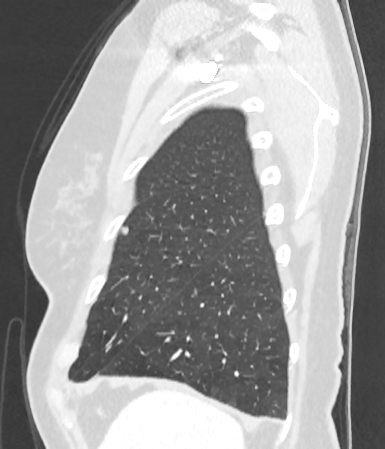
Chest CT, sagittal reformat, lung window.
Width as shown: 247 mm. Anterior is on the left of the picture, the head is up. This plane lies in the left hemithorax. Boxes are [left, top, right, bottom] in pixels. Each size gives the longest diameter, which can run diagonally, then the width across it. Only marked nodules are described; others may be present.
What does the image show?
This plane shows a nodule of about 6 mm in the left mid lung, anteriorly.
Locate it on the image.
Location on the image: [121, 227, 128, 234].